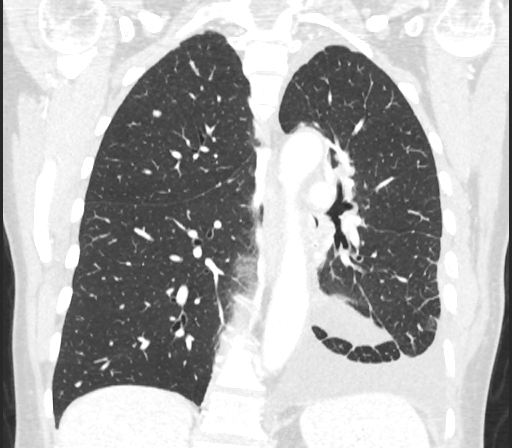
CT of the lungs, coronal reformatted image, lung window (level -550, width 1400 HU).
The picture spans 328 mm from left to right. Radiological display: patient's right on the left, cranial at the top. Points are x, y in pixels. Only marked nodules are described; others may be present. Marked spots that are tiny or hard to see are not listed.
Description: Lung nodule in the right upper lung, about 6 mm. It lies at (157, 113).
Impression: Upper zone of the right lung: lung nodule, mean diameter 6 mm.